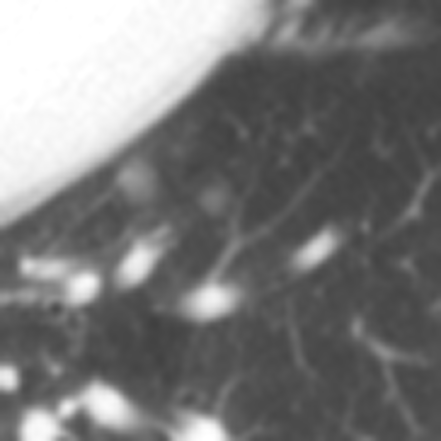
CT of the chest, axial slice, magnified, lung window.
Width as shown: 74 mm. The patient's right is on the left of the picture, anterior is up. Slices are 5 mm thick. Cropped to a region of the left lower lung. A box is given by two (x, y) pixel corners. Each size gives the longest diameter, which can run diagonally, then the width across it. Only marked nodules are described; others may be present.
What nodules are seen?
There are two pulmonary nodules on this slice. (1) 7 mm lung nodule in the left lower lung, within (117, 165)-(159, 203). (2) Lung nodule, 6 x 4 mm, in the left lung, within (204, 184)-(227, 212).